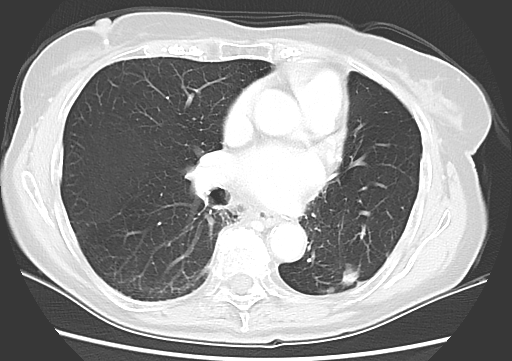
CT of the lungs, whole-chest slice followed by magnified views.
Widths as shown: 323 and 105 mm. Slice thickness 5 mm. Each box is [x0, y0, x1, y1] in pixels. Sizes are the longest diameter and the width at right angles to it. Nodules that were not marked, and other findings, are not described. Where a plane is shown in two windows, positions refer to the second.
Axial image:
Two nodules are seen on this slice. (1) 0.5 x 0.3 cm nodule in the left mid zone, posterior, within [326, 287, 334, 292]. (2) Solid nodule, 1.7 x 1.1 cm, in the left mid zone, posterior, within [339, 263, 359, 288].
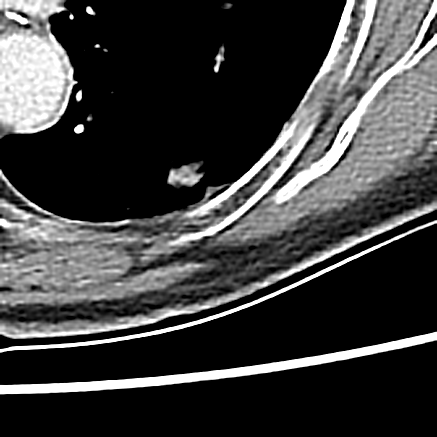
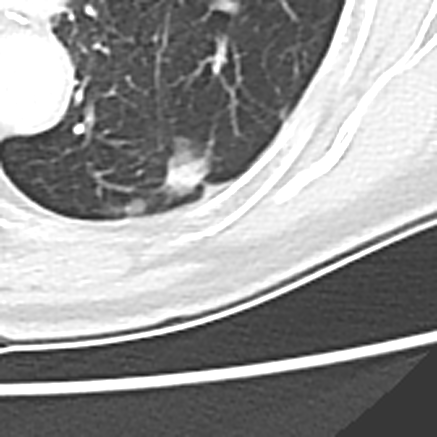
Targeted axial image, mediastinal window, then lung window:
There are two pulmonary nodules on this slice. (1) Nodule, 0.6 x 0.4 cm, within [124, 199, 146, 214]. (2) Solid nodule, 1.7 x 1.1 cm, within [158, 136, 211, 203].
IMPRESSION: Multiple pulmonary nodules in the left lung.